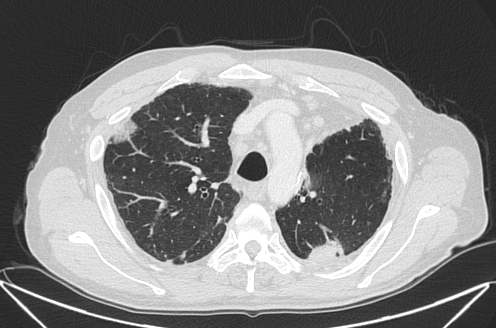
Chest CT with intravenous contrast, axial image through the upper lungs, lung window.
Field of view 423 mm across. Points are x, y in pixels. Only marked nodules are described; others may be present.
On this image: A nodule is seen in the upper zone of the right lung, anteriorly, in contact with the chest wall pleura; it measures about 2.4 x 1.4 cm on this slice. It lies at (129, 128).